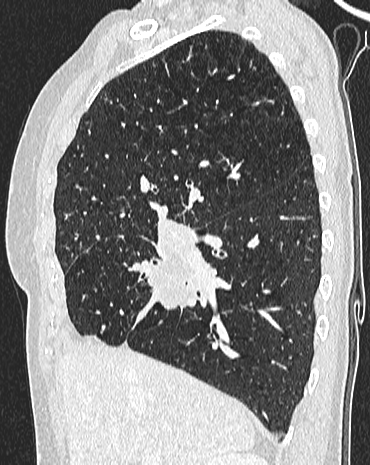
CT of the lungs with intravenous contrast, sagittal reformat, lung window (level -500, width 1500 HU).
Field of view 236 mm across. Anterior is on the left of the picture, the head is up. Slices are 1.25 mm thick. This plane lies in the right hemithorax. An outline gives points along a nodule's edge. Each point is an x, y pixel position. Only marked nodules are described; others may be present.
Findings: This plane shows an irregularly shaped solid mass of about 57 x 48 mm in the right lung. Outline: 159,222 157,248 162,258 157,265 143,263 151,271 151,301 172,309 195,303 200,295 210,295 217,283 196,246 193,230 177,222.
IMPRESSION: Right lung: solid mass, 57 mm.